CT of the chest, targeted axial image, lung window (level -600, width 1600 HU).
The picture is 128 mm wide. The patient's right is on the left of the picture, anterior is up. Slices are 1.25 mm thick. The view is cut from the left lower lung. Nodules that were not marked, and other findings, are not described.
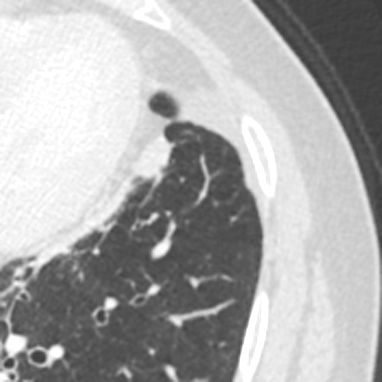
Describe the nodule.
A solid lesion is seen in the left lower zone; it measures about 18 by 11 mm on this slice.